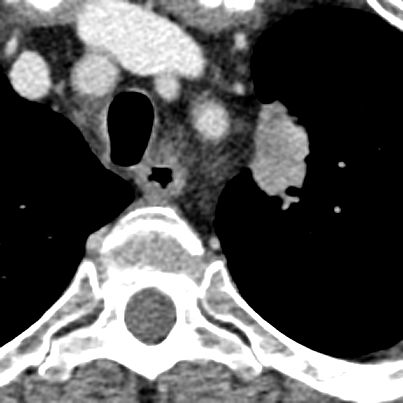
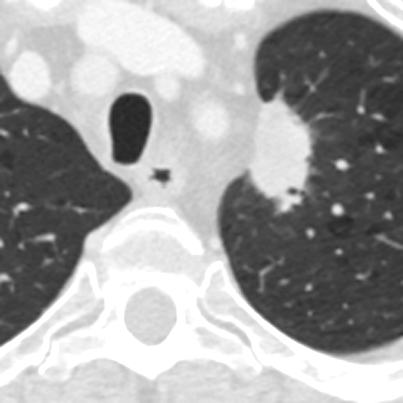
Chest CT, enlarged transverse slice, mediastinal window, then lung window.
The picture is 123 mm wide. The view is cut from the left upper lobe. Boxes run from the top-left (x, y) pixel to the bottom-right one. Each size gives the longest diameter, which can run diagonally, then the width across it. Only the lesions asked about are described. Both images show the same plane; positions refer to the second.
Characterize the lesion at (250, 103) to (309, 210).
Solid mass in the left upper lobe, against the mediastinum or hilum, about 33 x 19 mm. It is of soft-tissue attenuation, about 90 HU.